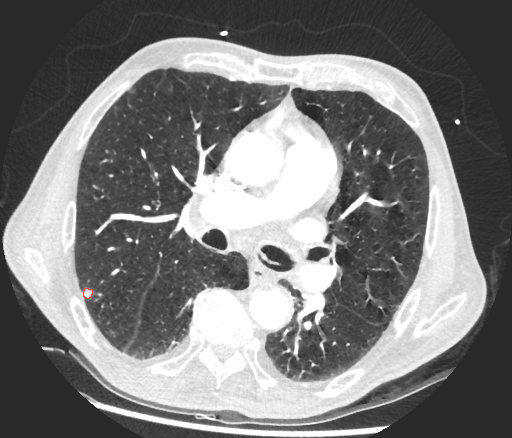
Thoracic CT with intravenous contrast, transverse slice, lung window settings.
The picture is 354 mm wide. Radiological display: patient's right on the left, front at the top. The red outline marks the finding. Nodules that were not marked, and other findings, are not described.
A solid nodule is seen in the right lung, posterior; it measures about 6 mm on this slice. It is of uniform soft-tissue density and hides the vessels within it.